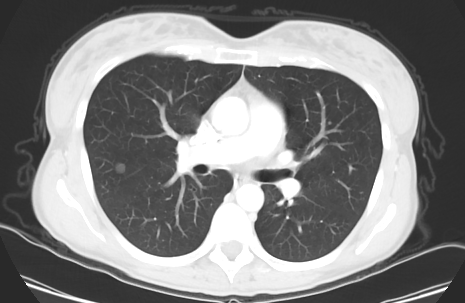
Thoracic CT, contrast-enhanced, transverse slice, lung window settings.
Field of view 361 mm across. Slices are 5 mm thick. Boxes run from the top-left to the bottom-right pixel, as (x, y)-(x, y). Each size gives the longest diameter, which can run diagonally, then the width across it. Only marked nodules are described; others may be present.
- Findings: There is a rounded nodule in the right mid zone, away from the chest wall, measuring about 8 mm.
- Position: Its bounding box is (116, 163)-(125, 173).
- Impression: Right mid zone: nodule, 8 mm in average diameter.